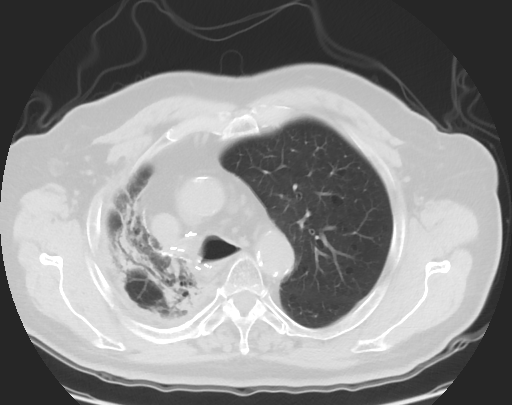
CT of the lungs, series of three axial images, cranial to caudal, lung window (level -500, width 1500 HU).
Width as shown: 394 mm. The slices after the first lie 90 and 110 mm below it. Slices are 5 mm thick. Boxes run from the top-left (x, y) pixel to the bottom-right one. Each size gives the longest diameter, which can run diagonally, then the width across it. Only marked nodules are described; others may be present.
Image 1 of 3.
No marked nodule on this slice.
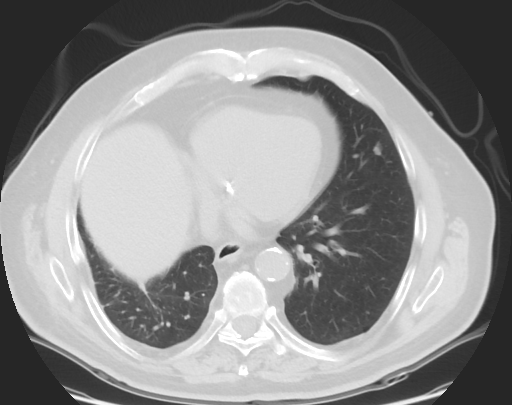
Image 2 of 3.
A pulmonary nodule is seen in the left lower zone, anterior; it measures about 0.8 x 0.6 cm on this slice. Position: (374, 147) to (382, 155).
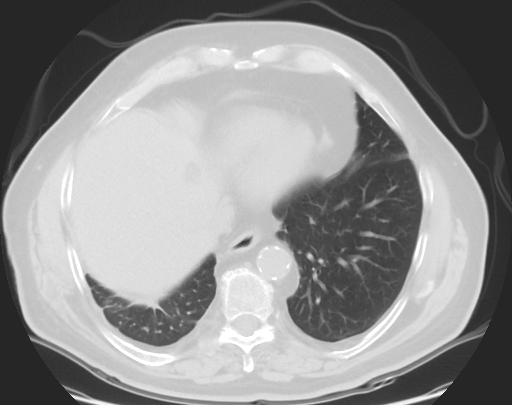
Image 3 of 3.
No nodule is marked on this slice.
IMPRESSION: Pulmonary nodule in the lower zone of the left lung, up to 0.8 cm on these images.